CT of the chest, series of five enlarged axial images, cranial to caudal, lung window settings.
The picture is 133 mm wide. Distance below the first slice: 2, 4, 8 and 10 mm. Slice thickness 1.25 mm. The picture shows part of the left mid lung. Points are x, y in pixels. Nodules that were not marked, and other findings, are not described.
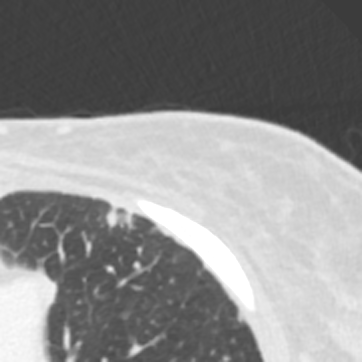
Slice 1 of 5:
Solid lung nodule in the left mid zone, about 0.7 x 0.5 cm. Location on the image: (114, 219).
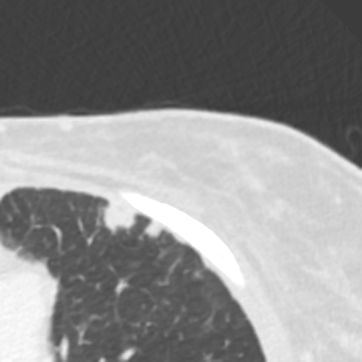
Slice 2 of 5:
This slice shows a solid lung nodule of about 1.2 x 1.0 cm in the left mid lung.
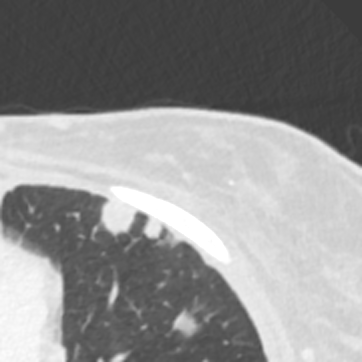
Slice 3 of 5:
This slice shows three pulmonary nodules. (1) 1.4 x 1.4 cm solid lung nodule in the mid zone of the left lung, at (116, 217). (2) 1.0 x 0.7 cm solid lung nodule in the mid zone of the left lung, at (153, 229). (3) Lung nodule, 1.0 x 0.8 cm, in the left lung, at (185, 325).
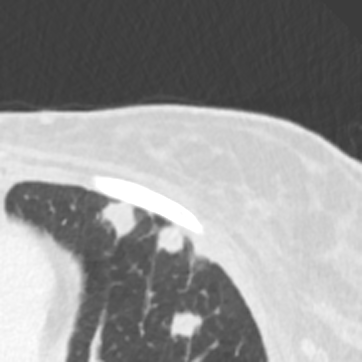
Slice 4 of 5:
This slice shows three pulmonary nodules. (1) Solid lung nodule, 1.5 x 1.3 cm, in the left mid zone, abutting the pleura, at (119, 218). (2) 1.2 x 1.1 cm solid lung nodule in the left mid lung, against the costal pleura, at (170, 239). (3) 1.3 x 1.1 cm lung nodule in the left lung, surrounded by aerated lung, at (184, 323).
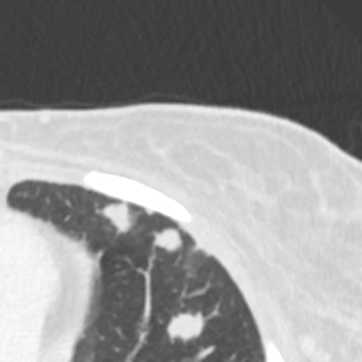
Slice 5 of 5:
This slice shows three pulmonary nodules. (1) Solid lung nodule, 1.3 x 0.9 cm, in the left mid lung, at (118, 214). (2) Solid lung nodule, 1.2 x 1.0 cm, in the left mid lung, at (170, 241). (3) Lung nodule, 1.4 x 1.1 cm, in the left lung, away from the chest wall, at (184, 329).
Summary: Multiple pulmonary nodules in the left lung.